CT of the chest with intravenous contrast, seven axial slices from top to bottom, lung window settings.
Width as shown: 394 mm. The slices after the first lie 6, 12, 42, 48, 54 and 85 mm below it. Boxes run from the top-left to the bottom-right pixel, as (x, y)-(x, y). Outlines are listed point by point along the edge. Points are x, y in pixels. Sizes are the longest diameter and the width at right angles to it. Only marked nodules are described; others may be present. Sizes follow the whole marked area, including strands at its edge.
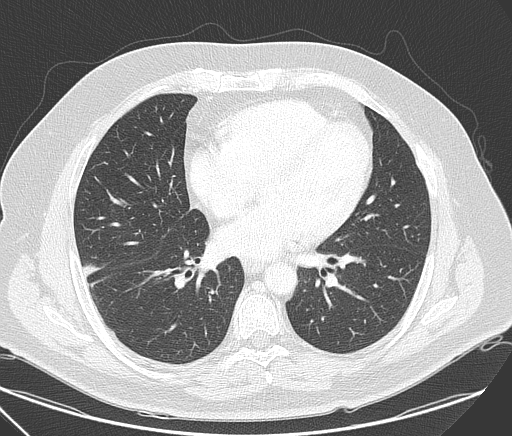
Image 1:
A solid nodule is seen in the mid zone of the right lung; it measures about 14 x 11 mm on this slice. It is larger on the slices above. Location on the image: (83, 264)-(101, 278).
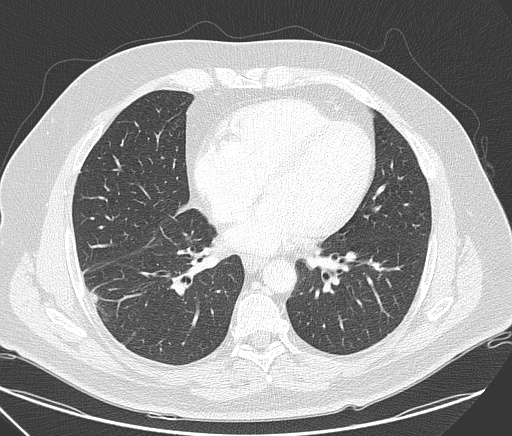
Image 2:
Solid mass in the right lower zone, posteriorly, about 11 x 5 mm. This slice passes near its upper edge. Position: (90, 292)-(97, 304).
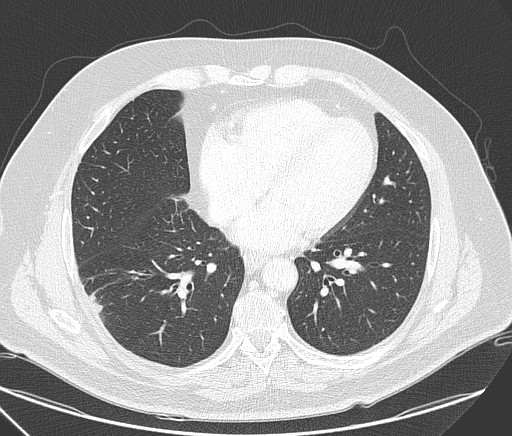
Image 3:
Solid mass in the right lower zone, posteriorly, about 16 x 8 mm. It is larger on the slices below. Outline: (93, 294) (90, 296) (90, 299) (95, 309) (99, 313) (102, 310) (103, 306) (96, 302) (96, 297).
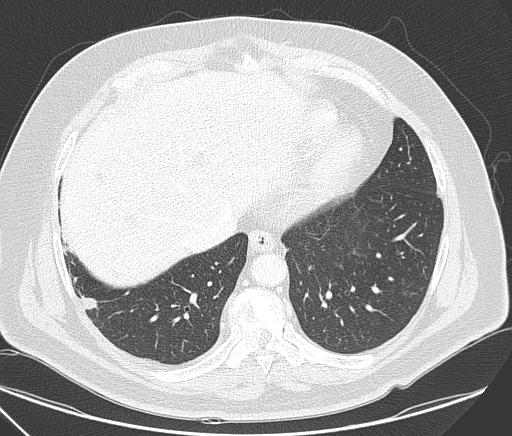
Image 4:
This slice shows a solid mass of about 14 x 11 mm in the right lower zone, posteriorly. It is larger on the slices above. It lies within (82, 297)-(97, 310).
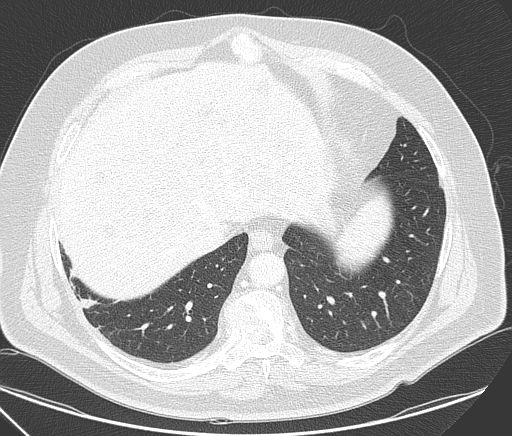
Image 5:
Solid mass in the right lower zone, posteriorly, about 15 x 9 mm. It is larger on the slices above. Position: (79, 298)-(97, 309).
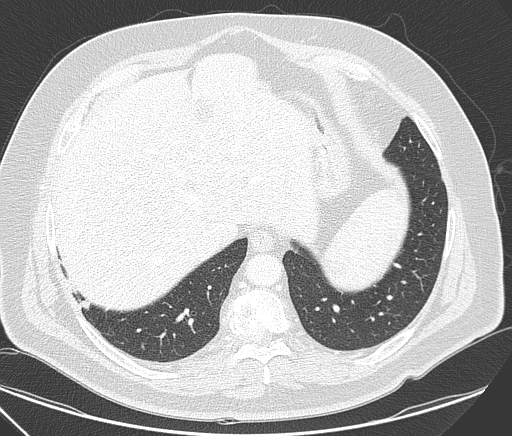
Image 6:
Solid mass in the right lower lung, posteriorly, about 9 x 7 mm. It is larger on the slices above. Its bounding box is (80, 301)-(89, 310).
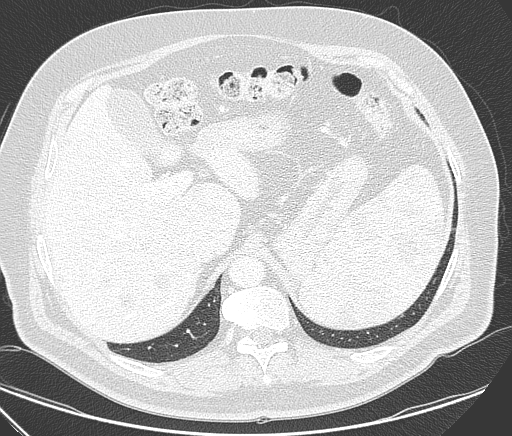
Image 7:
No nodule is marked on this slice.
Impression: Two nodules are seen on these slices in the right lung.